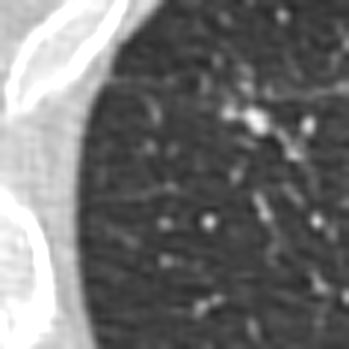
CT of the chest, magnified transverse slice, lung window settings.
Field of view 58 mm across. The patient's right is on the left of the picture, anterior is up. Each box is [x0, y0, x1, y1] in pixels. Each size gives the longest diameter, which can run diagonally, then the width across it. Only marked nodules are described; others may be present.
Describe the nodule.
Nodule in the lung, about 0.5 x 0.4 cm.
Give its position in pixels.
It lies within [248, 109, 271, 135].